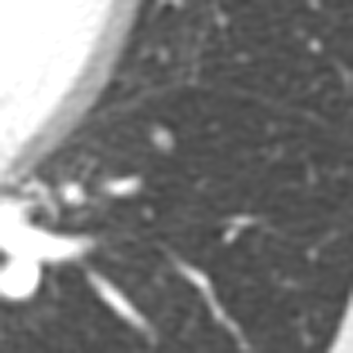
CT of the lungs, magnified axial slice, lung window.
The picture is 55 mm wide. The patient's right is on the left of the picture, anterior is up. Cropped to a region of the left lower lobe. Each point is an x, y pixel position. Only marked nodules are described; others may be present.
Findings: There is a lung nodule in the left lower lobe, measuring about 0.4 x 0.3 cm. Position: (164, 139).